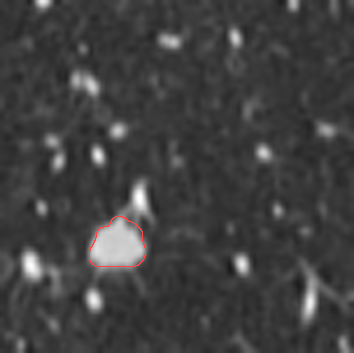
CT of the lungs, targeted coronal reformat, lung window (level -450, width 1500 HU).
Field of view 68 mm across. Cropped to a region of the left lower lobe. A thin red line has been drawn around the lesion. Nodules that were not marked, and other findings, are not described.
- Findings: A solid nodule is seen in the left lower lobe; it measures about 11 x 10 mm on this plane.